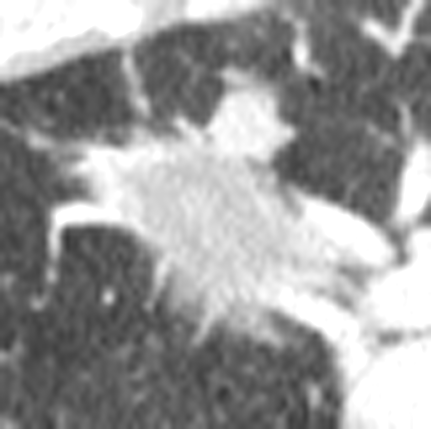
CT of the chest, targeted sagittal reformatted image, lung window (level -550, width 1400 HU).
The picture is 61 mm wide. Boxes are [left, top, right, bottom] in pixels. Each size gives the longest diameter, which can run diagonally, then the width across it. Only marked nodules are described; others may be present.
On this image: A round solid nodule is seen in the lung; it measures about 11 by 10 mm on this plane. Its bounding box is [214, 84, 287, 147].
IMPRESSION: Solid nodule in the lung, 11 mm.